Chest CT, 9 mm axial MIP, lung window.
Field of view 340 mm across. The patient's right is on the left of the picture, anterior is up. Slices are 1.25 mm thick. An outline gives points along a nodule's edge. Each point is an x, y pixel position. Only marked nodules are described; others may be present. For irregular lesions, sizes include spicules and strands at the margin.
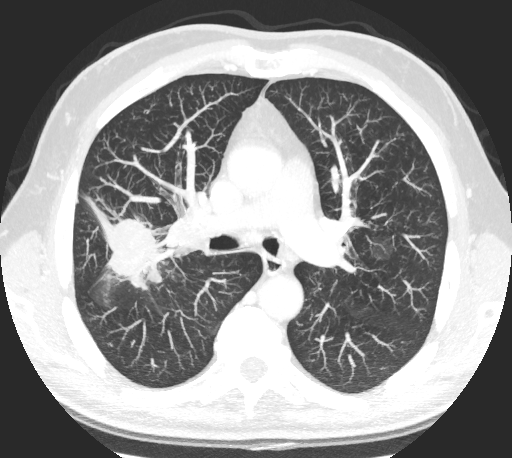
FINDINGS: Solid mass in the mid zone of the right lung, about 65 x 39 mm. Its outline runs through 93,206 114,251 108,264 146,288 139,273 169,253 158,252 151,235 155,230 137,219 112,226.
Impression: 65 mm solid mass in the right mid lung.